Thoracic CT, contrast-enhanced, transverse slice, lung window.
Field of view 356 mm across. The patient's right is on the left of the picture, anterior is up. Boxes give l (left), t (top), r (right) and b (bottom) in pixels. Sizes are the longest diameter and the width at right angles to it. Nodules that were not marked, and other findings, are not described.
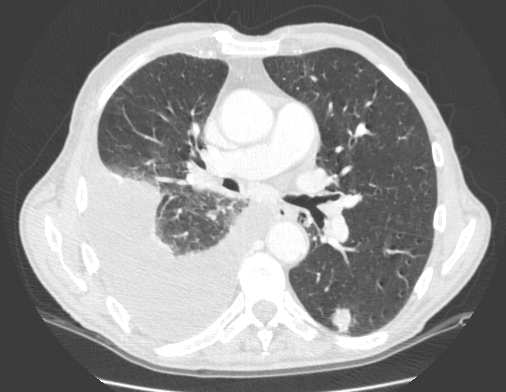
On this image: This slice shows a solid lung mass of about 18 by 15 mm in the left lung, posterior. It is larger on the slices above. Its bounding box is l=331, t=309, r=351, b=333.